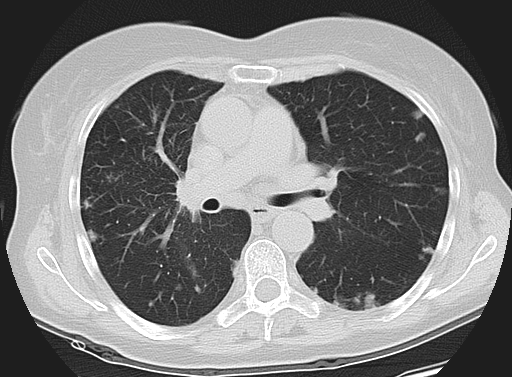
Thoracic CT, seven axial slices from top to bottom, lung window settings.
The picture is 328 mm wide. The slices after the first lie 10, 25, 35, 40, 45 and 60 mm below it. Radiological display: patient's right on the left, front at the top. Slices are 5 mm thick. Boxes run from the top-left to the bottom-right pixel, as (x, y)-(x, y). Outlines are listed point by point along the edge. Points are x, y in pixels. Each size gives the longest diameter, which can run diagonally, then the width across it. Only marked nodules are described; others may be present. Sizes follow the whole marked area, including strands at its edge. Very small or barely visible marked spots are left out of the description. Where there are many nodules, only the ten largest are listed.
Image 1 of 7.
At least ten nodules are seen on this slice. (1) Nodule, 6 mm, in the right mid lung, within (84, 200)-(90, 209). (2) 9 x 5 mm nodule in the right mid lung, in contact with the chest wall pleura, within (89, 229)-(97, 242). (3) 3 mm nodule in the mid zone of the right lung, anteriorly, peripheral, at (116, 106). (4) Nodule, 5 mm, in the right mid zone, posterior, within (176, 285)-(182, 290). (5) Nodule, 5 mm, in the mid zone of the right lung, posterior, away from the chest wall, within (194, 285)-(200, 293). (6) 12 x 5 mm nodule in the right mid zone, posteriorly, within (232, 260)-(239, 278). (7) Irregular nodule or cluster of touching nodules, 5 x 3 mm, in the mid zone of the left lung, posterior, within (311, 287)-(317, 293). (8) 6 mm nodule in the left mid zone, anterior, within (413, 111)-(422, 118). (9) 8 x 6 mm nodule in the left mid zone, anteriorly, peripheral, within (416, 132)-(425, 142). (10) 6 mm nodule in the left mid zone, in contact with the chest wall pleura, within (439, 187)-(447, 194).
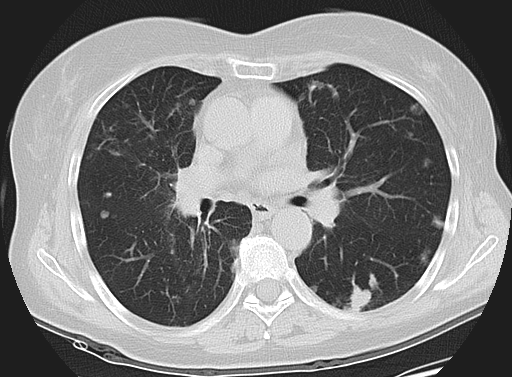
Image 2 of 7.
This slice shows at least eight nodules. (1) Nodule, 6 mm, in the mid zone of the right lung, within (101, 211)-(108, 219). (2) 6 mm nodule in the right mid zone, anteriorly, against the mediastinum or hilum, within (189, 98)-(195, 106). (3) Cluster of touching nodules or irregular nodule, 20 x 7 mm, in the mid zone of the right lung, posterior, abutting the mediastinal or hilar structures, within (230, 240)-(238, 270). (4) 8 x 4 mm nodule in the left mid lung, anterior, close to the pleura, within (313, 81)-(323, 87). (5) 26 x 17 mm irregular nodule or cluster of touching nodules in the left lower lobe, posterior, outline (371, 293) (369, 290) (362, 291) (357, 285) (354, 285) (354, 292) (349, 305) (340, 307) (337, 305) (339, 301) (332, 304) (346, 311) (356, 312) (370, 299). (6) 10 x 9 mm nodule in the left mid lung, anteriorly, against the costal pleura, outline (413, 103) (410, 106) (411, 113) (415, 115) (421, 115) (424, 111) (417, 102). (7) 6 x 4 mm nodule in the left mid lung, at (427, 163). (8) Nodule, 9 x 7 mm, in the left mid lung, within (432, 216)-(443, 229).
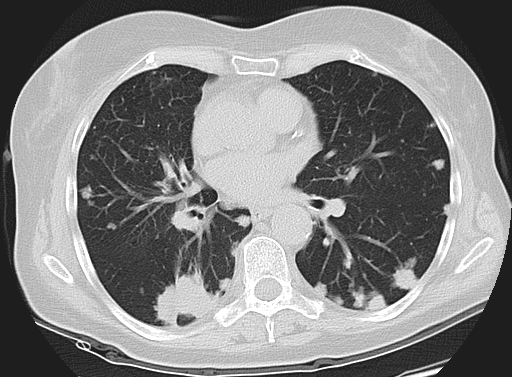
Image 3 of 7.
This slice shows at least 11 lesions. (1) 15 x 7 mm cluster of touching nodules or irregular nodule in the right mid lung, within (81, 184)-(94, 206). (2) 6 x 4 mm nodule in the right lung, surrounded by aerated lung, within (107, 223)-(116, 229). (3) Irregular mass or group of merging nodules, 54 x 30 mm, in the right lower lobe, posteriorly, outline (231, 280) (223, 278) (219, 282) (221, 289) (211, 293) (199, 271) (182, 274) (157, 297) (157, 318) (177, 325) (175, 317) (181, 311) (200, 317). (4) Nodule, 6 x 3 mm, in the right lung, at (234, 250). (5) 10 x 8 mm nodule in the right lung, outline (236, 219) (239, 225) (246, 227) (249, 222) (250, 216) (242, 215). (6) 24 x 16 mm solid nodule in the left lower lobe, posterior, outline (351, 290) (354, 298) (352, 307) (356, 310) (374, 310) (386, 304) (384, 297) (376, 291) (371, 292) (367, 295) (363, 292) (362, 287) (358, 291). (7) Solid nodule, 22 x 16 mm, in the left lower lobe, posteriorly, outline (414, 258) (408, 259) (405, 262) (403, 269) (394, 274) (393, 280) (397, 287) (409, 291) (417, 282) (418, 279) (413, 273) (413, 269) (416, 265) (416, 261). (8) Nodule, 5 mm, in the mid zone of the left lung, anterior, within (429, 122)-(436, 127). (9) Nodule, 10 x 9 mm, in the left mid lung, subpleural, outline (431, 162) (437, 170) (441, 170) (445, 167) (445, 159) (436, 158). (10) 8 x 4 mm nodule in the left mid zone, against the costal pleura, at (447, 206).
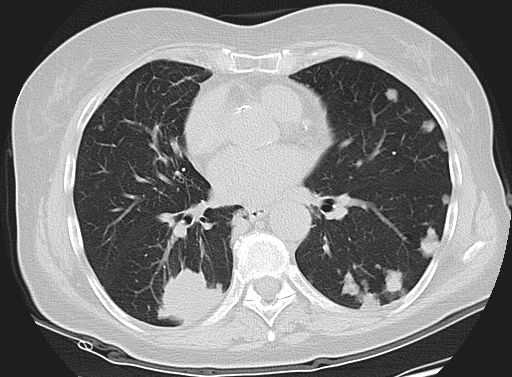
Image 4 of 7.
This slice shows at least ten lesions. (1) 4 mm nodule in the right lung, anteriorly, close to the pleura, at (101, 129). (2) 45 x 33 mm solid mass in the right lower lobe, posteriorly, outline (186, 268) (175, 279) (170, 277) (163, 290) (162, 307) (158, 309) (159, 317) (179, 320) (183, 324) (205, 314) (223, 295) (220, 284) (208, 287) (201, 272) (198, 274). (3) 26 x 14 mm cluster of touching nodules or irregular nodule in the right lung, outline (243, 210) (238, 211) (232, 219) (230, 235) (231, 248) (236, 239) (251, 230) (251, 226) (243, 219) (246, 215). (4) 30 x 19 mm cluster of touching nodules or irregular nodule in the left lower lobe, posterior, outline (348, 272) (342, 296) (346, 293) (356, 295) (355, 298) (362, 302) (360, 309) (378, 307) (379, 299) (368, 292) (367, 281) (360, 281) (362, 291). (5) 11 x 7 mm nodule in the left lung, anteriorly, peripheral, within (386, 89)-(397, 103). (6) Solid nodule, 16 x 13 mm, in the left lower lobe, posteriorly, outline (387, 268) (386, 271) (388, 275) (385, 282) (388, 290) (399, 290) (402, 283) (401, 273) (398, 270) (393, 271). (7) Nodule, 10 x 9 mm, in the left mid zone, anterior, in contact with the chest wall pleura, outline (433, 119) (422, 122) (422, 129) (424, 131) (430, 131) (436, 125). (8) 21 x 12 mm nodule in the left lung, posterior, outline (433, 227) (430, 227) (428, 229) (428, 233) (424, 238) (422, 238) (419, 247) (421, 255) (426, 259) (430, 258) (439, 243) (439, 237). (9) 8 x 4 mm nodule in the left lung, against the costal pleura, within (440, 141)-(446, 151). (10) Nodule, 8 x 5 mm, in the left lung, within (442, 194)-(449, 205).
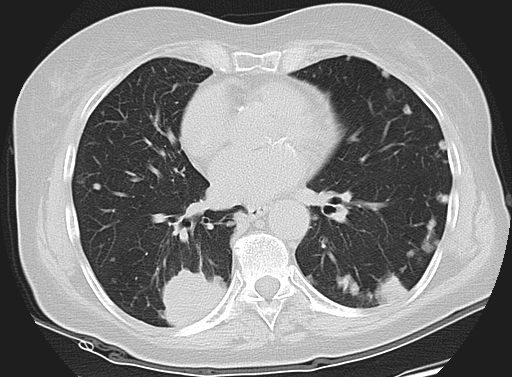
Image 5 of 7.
Numerous pulmonary lesions are seen on this slice. (1) Solid mass, 47 x 34 mm, in the right lower lobe, posteriorly, outline (222, 277) (217, 276) (209, 283) (203, 272) (192, 272) (187, 268) (172, 276) (164, 289) (163, 314) (168, 325) (192, 323) (209, 313) (221, 300) (228, 286). (2) Irregular nodule or cluster of touching nodules, 24 x 14 mm, in the right lung, outline (241, 211) (233, 214) (233, 217) (236, 219) (235, 223) (227, 223) (227, 226) (232, 226) (234, 228) (230, 238) (231, 247) (234, 241) (242, 235) (248, 227) (247, 215). (3) 17 x 13 mm irregular nodule or cluster of touching nodules in the left lower lobe, posterior, outline (337, 277) (337, 289) (341, 285) (343, 292) (348, 289) (353, 295) (357, 294) (359, 287) (350, 274) (344, 277). (4) 27 x 19 mm solid nodule in the left lower lobe, posterior, outline (408, 290) (402, 284) (395, 273) (387, 276) (379, 284) (374, 293) (367, 292) (367, 295) (369, 298) (372, 298) (374, 293) (379, 303) (385, 304) (398, 299). (5) 8 x 6 mm nodule in the left lung, anterior, peripheral, within (403, 103)-(412, 114). (6) 6 x 4 mm nodule in the left lung, posteriorly, within (407, 250)-(414, 257). (7) Cluster of touching nodules or irregular nodule, 13 x 10 mm, in the left lung, posterior, outline (440, 240) (434, 240) (436, 244) (435, 246) (425, 240) (422, 244) (422, 249) (426, 253) (431, 253) (440, 243). (8) 9 x 6 mm nodule in the left lung, posteriorly, within (425, 219)-(437, 231). (9) 6 mm nodule in the left lung, abutting the pleura, within (439, 141)-(446, 149). (10) Nodule, 8 mm, in the left lung, within (439, 195)-(448, 205).
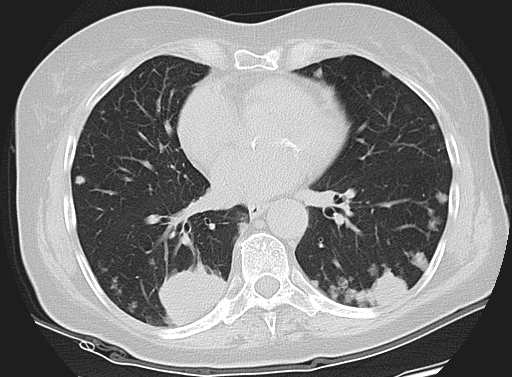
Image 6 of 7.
Numerous pulmonary lesions are seen on this slice. (1) 7 x 5 mm nodule in the right lower zone, subpleural, within (75, 177)-(84, 184). (2) 10 x 5 mm nodule in the lower zone of the right lung, posterior, peripheral, within (111, 275)-(117, 290). (3) 7 x 4 mm nodule in the right lower zone, posterior, subpleural, within (129, 302)-(137, 311). (4) Solid mass, 47 x 37 mm, in the right lower lobe, posteriorly, outline (200, 262) (181, 270) (172, 269) (161, 284) (158, 297) (166, 312) (166, 324) (171, 327) (177, 327) (207, 315) (212, 311) (224, 290) (225, 282) (215, 275) (209, 275). (5) 8 x 5 mm nodule in the right lung, within (237, 223)-(247, 233). (6) 6 mm nodule in the left lung, anteriorly, close to the pleura, within (313, 68)-(322, 77). (7) 52 x 29 mm irregular mass or group of merging nodules in the left lower lobe, posteriorly, within (329, 262)-(409, 306). (8) 16 x 11 mm nodule in the left lung, posteriorly, outline (409, 251) (409, 254) (411, 256) (410, 262) (424, 271) (428, 263) (423, 252) (417, 252) (414, 254) (413, 250). (9) 15 x 11 mm nodule in the left lung, posterior, within (428, 209)-(441, 231). (10) Nodule, 10 x 7 mm, in the left lung, against the costal pleura, within (437, 191)-(449, 204).
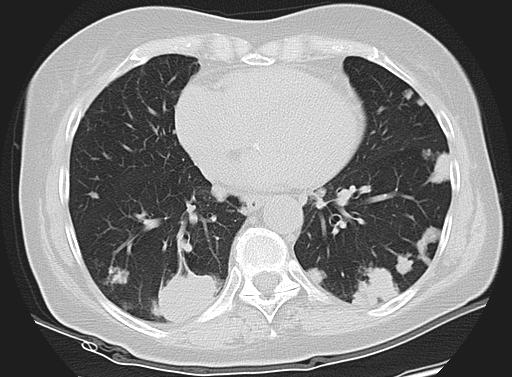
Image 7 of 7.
At least ten lesions are seen on this slice. (1) 15 x 13 mm solid nodule in the right lower lobe, posteriorly, outline (110, 267) (109, 272) (111, 281) (117, 284) (126, 284) (126, 277) (129, 273) (129, 270). (2) 50 x 30 mm solid mass in the right lower lobe, posteriorly, outline (222, 279) (211, 276) (194, 276) (190, 273) (175, 275) (158, 292) (156, 301) (152, 301) (152, 312) (156, 316) (169, 320) (184, 321) (205, 311) (216, 300) (221, 291). (3) Nodule, 13 x 9 mm, in the lower zone of the left lung, posteriorly, outline (307, 271) (312, 279) (318, 283) (326, 278) (326, 273) (324, 271) (320, 271) (317, 268) (313, 268). (4) Solid mass, 33 x 23 mm, in the left lower lobe, posteriorly, abutting the pleura, outline (398, 283) (393, 283) (387, 268) (368, 269) (365, 277) (369, 282) (359, 282) (359, 287) (352, 294) (351, 303) (366, 306) (387, 300) (398, 292). (5) 13 x 13 mm solid nodule in the left lower lobe, posterior, against the costal pleura, outline (398, 256) (396, 269) (402, 275) (410, 272) (412, 270) (412, 264) (414, 260) (408, 259) (405, 256). (6) Nodule, 8 mm, in the left lower lung, anteriorly, against the costal pleura, within (403, 88)-(412, 99). (7) Nodule, 6 x 4 mm, in the left lower zone, anteriorly, against the costal pleura, within (416, 99)-(424, 106). (8) 8 mm nodule in the left lower zone, subpleural, within (422, 148)-(433, 160). (9) Cluster of touching nodules or irregular nodule, 26 x 15 mm, in the left lower lobe, posterior, in contact with the chest wall pleura, outline (433, 225) (429, 225) (416, 243) (419, 252) (417, 258) (426, 264) (431, 262) (427, 256) (427, 246) (434, 244) (441, 233) (441, 229). (10) 24 x 15 mm nodule in the lower zone of the left lung, abutting the pleura, outline (448, 153) (441, 153) (438, 155) (439, 156) (435, 162) (435, 168) (430, 174) (427, 183) (439, 185) (448, 180).
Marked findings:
Multiple pulmonary lesions in both lungs.